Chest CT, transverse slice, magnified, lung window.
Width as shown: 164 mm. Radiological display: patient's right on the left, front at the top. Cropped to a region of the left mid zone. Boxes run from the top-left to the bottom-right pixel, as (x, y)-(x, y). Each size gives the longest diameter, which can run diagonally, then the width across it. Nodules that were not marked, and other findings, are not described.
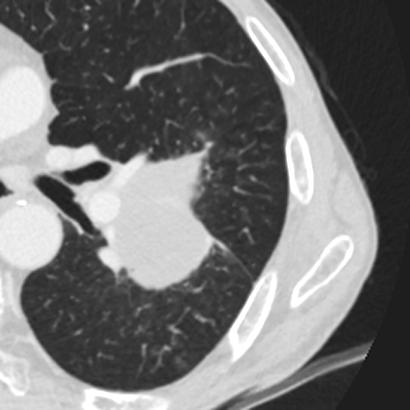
FINDINGS: A solid lung mass is seen in the left mid lung; it measures about 6.2 x 4.2 cm on this slice. It is larger on the slices below. Location on the image: (114, 148)-(213, 292).